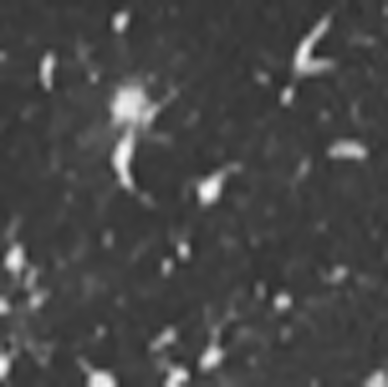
CT of the chest, enlarged sagittal reformatted image, lung window (level -550, width 1400 HU).
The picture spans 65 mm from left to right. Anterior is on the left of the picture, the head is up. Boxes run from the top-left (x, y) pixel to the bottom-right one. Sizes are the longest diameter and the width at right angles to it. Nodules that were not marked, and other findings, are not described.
On this image: Solid nodule in the lung, about 7 mm. Its bounding box is (116, 89) to (147, 126).